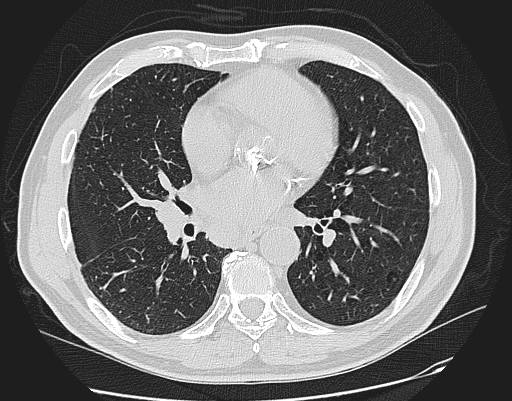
Chest CT, non-contrast, axial slice through the mid lungs, lung window (level -450, width 1500 HU).
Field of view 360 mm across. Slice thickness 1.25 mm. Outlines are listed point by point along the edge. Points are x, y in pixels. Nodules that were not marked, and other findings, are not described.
FINDINGS: There is a solid mass in the right mid zone, against the mediastinum or hilum, measuring about 30 by 19 mm. It is dense throughout, with no ground-glass part. Its edge follows (164, 202) (159, 206) (158, 218) (164, 226) (165, 230) (167, 231) (168, 239) (171, 242) (175, 243) (181, 236) (182, 227) (185, 222) (185, 217) (181, 211) (172, 203).
Summary: 30 mm solid mass in the mid zone of the right lung.